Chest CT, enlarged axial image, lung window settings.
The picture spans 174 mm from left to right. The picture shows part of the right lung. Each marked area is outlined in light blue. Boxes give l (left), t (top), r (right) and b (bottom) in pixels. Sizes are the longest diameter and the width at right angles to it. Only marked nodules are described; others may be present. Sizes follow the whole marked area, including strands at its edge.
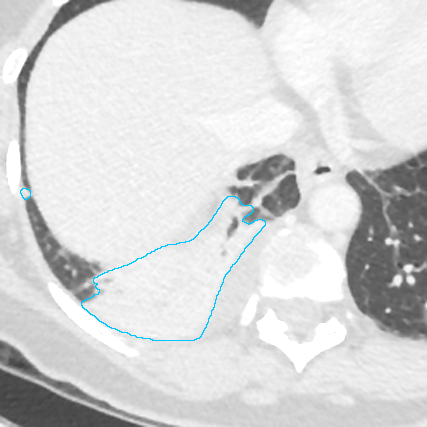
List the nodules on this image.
At least two lesions are seen on this slice. (1) Nodule, 4 mm, in the right lung, within l=22, t=190, r=28, b=197. (2) 81 x 46 mm irregular mass or group of merging nodules in the right lung, within l=83, t=198, r=263, b=338.